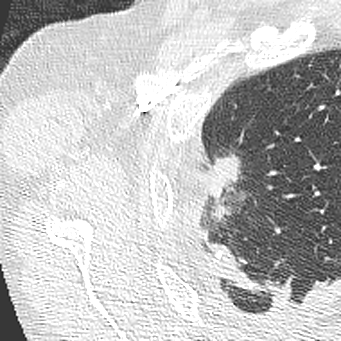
Chest CT, five magnified axial slices from top to bottom, lung window.
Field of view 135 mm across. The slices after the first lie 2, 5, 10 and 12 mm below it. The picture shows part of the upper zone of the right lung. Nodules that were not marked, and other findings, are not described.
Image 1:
Nodule in the upper zone of the right lung, about 1.8 x 1.1 cm.
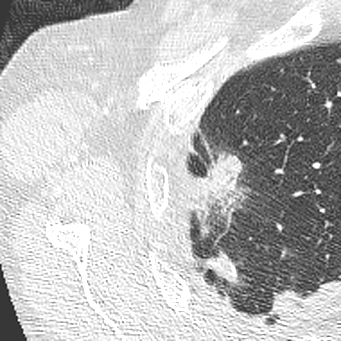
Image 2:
A nodule is seen in the right upper zone, subpleural; it measures about 2.4 x 1.7 cm on this slice.
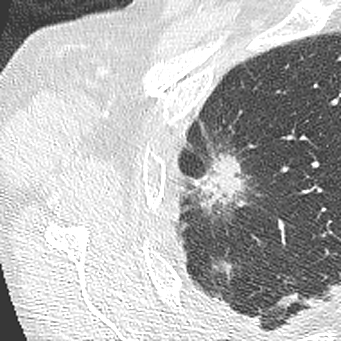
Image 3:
A nodule is seen in the right upper lung, peripheral; it measures about 2.5 x 1.6 cm on this slice.
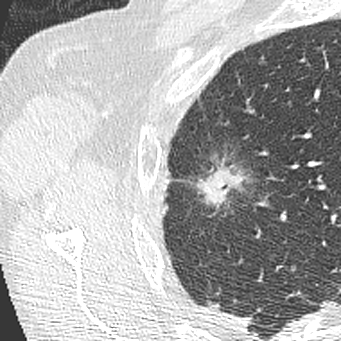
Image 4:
This slice shows a nodule of about 1.9 x 1.5 cm in the right upper lung.
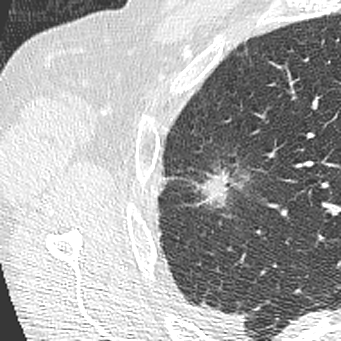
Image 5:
A nodule is seen in the right upper lung; it measures about 1.7 x 1.2 cm on this slice.
Summary: Nodule in the upper zone of the right lung, up to 2.5 cm on these images.